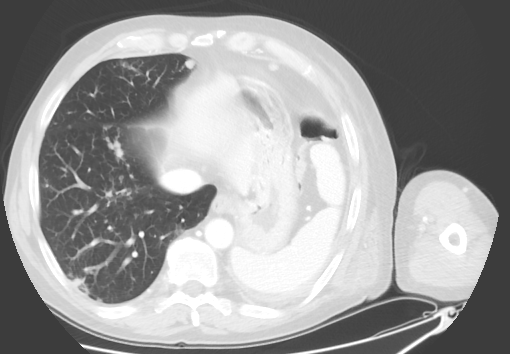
Chest CT, contrast-enhanced, axial slice, lung window.
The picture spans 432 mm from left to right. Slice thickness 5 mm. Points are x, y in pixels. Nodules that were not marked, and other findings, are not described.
Description: Two nodules are seen on this slice. (1) 8 by 6 mm solid nodule in the right lung, posterior, at (77, 282). (2) 8 mm nodule, anteriorly, at (191, 64).
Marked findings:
Multiple pulmonary nodules, up to 8 mm here.